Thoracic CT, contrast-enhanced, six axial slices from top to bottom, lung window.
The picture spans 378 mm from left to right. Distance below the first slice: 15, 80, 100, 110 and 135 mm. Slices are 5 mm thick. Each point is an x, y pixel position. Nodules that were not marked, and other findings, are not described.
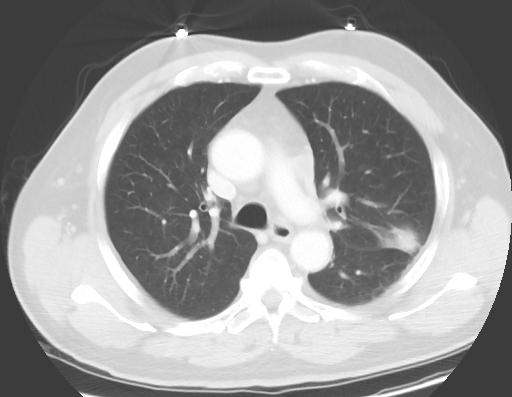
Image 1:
Solid mass in the left lung, about 29 x 19 mm. Location on the image: (404, 240).
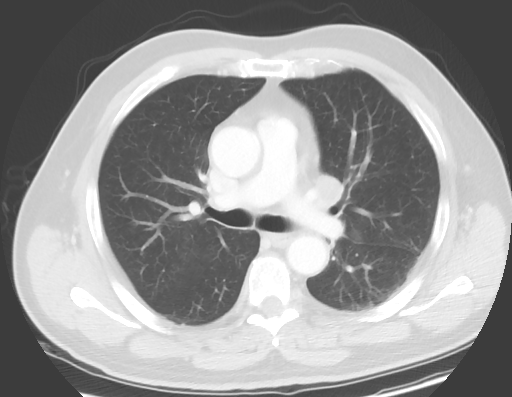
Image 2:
No nodule is recorded at this level.
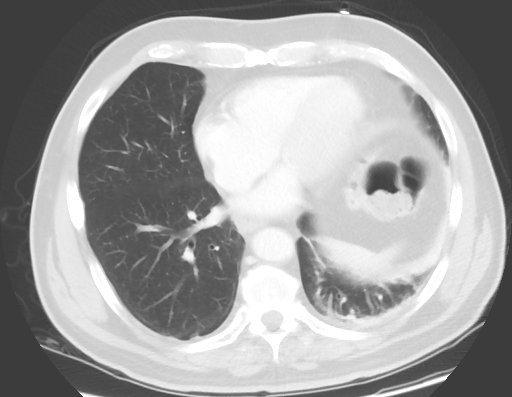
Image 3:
No nodule is marked on this slice.
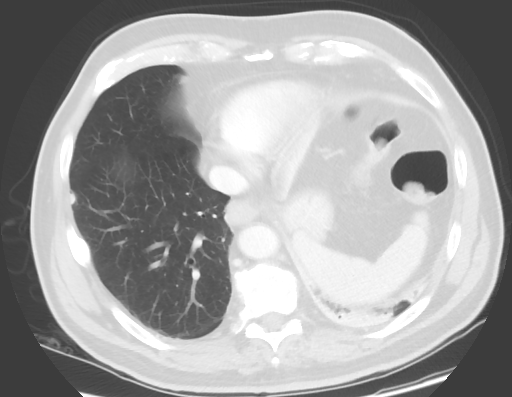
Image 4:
Lesion in the right lower lung, about 11 x 4 mm. Position: (73, 196).
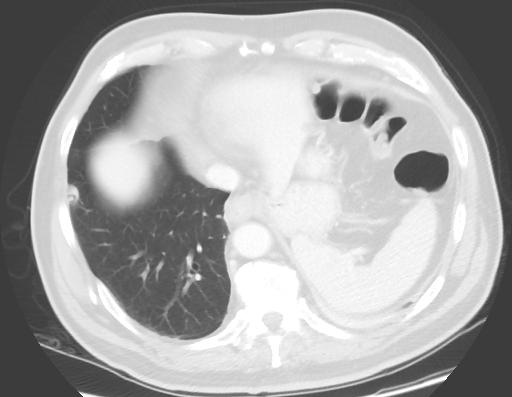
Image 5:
An elongated lesion is seen in the right lower zone, abutting the pleura; it measures about 18 x 8 mm on this slice. Location on the image: (73, 193).
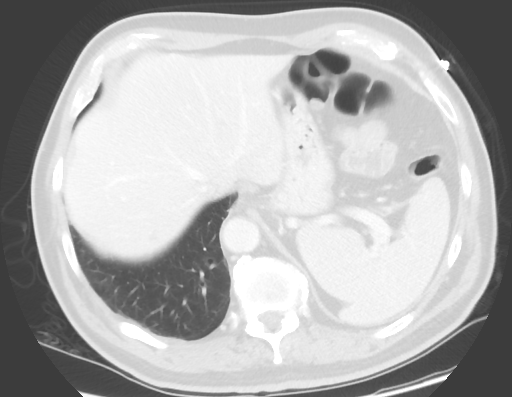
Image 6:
No marked nodule on this slice.
Impression: Two nodules are seen on these slices, one in each lung.